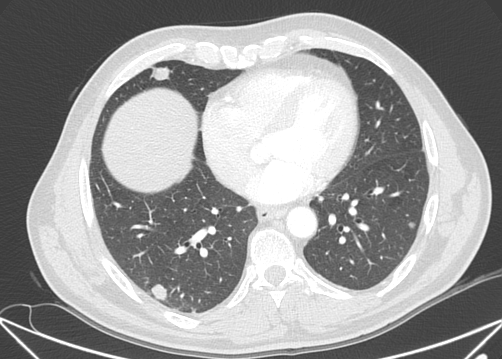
Chest CT with intravenous contrast, whole-chest slice followed by magnified views.
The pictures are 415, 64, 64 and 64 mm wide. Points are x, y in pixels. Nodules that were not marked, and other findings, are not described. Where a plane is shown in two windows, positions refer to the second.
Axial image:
Three nodules are seen on this slice. (1) 15 by 12 mm solid nodule in the right lower lobe, posteriorly, against the costal pleura, at (159, 292). (2) 14 by 12 mm solid nodule in the lower zone of the right lung, anterior, at (161, 74). (3) 6 mm nodule in the lower zone of the left lung, posterior, at (412, 224).
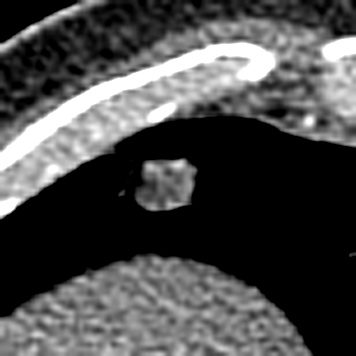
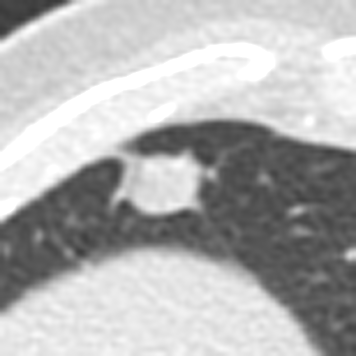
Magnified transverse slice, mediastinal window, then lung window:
There is a solid nodule in the lung, measuring about 14 by 12 mm.
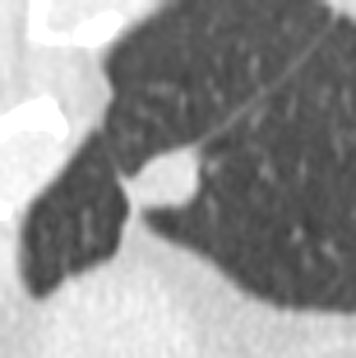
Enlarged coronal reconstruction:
This plane shows a solid nodule of about 14 by 12 mm in the lung.
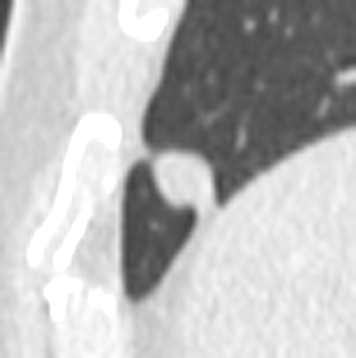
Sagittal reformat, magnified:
There is a solid nodule in the lung, measuring about 14 by 12 mm.
Summary: Multiple pulmonary nodules in both lungs.